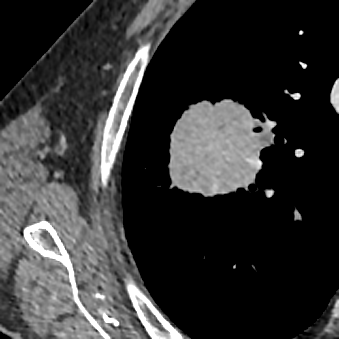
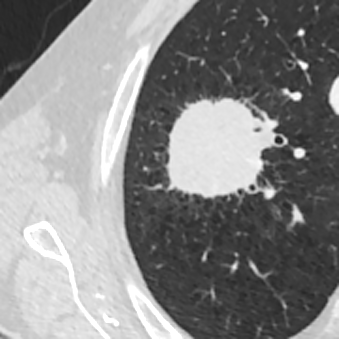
Thoracic CT, one mass in several planes.
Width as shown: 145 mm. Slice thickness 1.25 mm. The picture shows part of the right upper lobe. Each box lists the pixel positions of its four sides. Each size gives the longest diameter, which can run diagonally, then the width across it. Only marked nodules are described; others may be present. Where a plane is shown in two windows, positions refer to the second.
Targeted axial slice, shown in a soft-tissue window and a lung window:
Solid mass in the right upper lobe, away from the chest wall, about 53 x 44 mm. It is of uniform soft-tissue density and hides the vessels within it. It is of soft-tissue attenuation, about 80 HU. It lies within left=168, top=100, right=276, bottom=196.
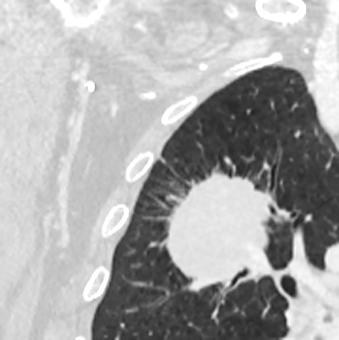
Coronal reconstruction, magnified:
About 52 x 42 mm here. Position: left=168, top=175, right=270, bottom=285.
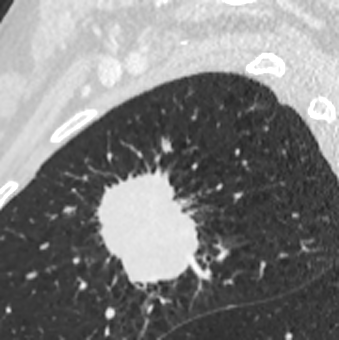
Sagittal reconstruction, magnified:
The mass measures about 50 x 45 mm here. It lies within left=99, top=175, right=197, bottom=282.
Conclusion: Solid mass in the right upper lobe. It has a volume of about 43 mL and a craniocaudal extent of 48 mm.